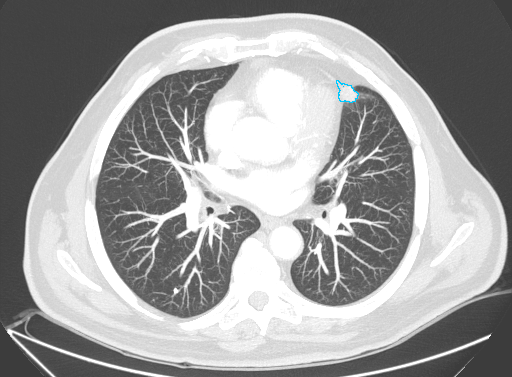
CT of the chest with intravenous contrast, axial MIP over 12 mm, lung window (level -600, width 1600 HU).
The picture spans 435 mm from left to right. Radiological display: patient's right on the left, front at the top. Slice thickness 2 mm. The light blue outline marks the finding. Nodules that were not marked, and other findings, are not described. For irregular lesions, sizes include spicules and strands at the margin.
FINDINGS: This projection shows an irregularly shaped solid nodule of about 22 by 14 mm in the mid zone of the left lung, anteriorly.
Summary: 22 mm solid nodule in the left mid lung.